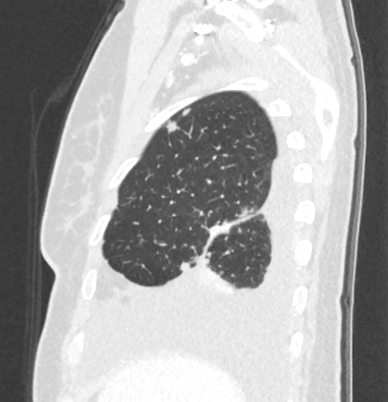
Thoracic CT, contrast-enhanced, sagittal reconstruction, lung window settings.
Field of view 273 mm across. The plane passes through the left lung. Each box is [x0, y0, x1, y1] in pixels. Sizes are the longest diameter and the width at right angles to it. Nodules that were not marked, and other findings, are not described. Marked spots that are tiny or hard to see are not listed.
Findings: At least two nodules are seen on this plane. (1) Solid lung nodule, 8 mm, in the left lung, within [168, 122, 176, 131]. (2) Lung nodule, 5 mm, in the left lung, within [184, 109, 190, 114].
IMPRESSION: Multiple pulmonary nodules, up to 8 mm here.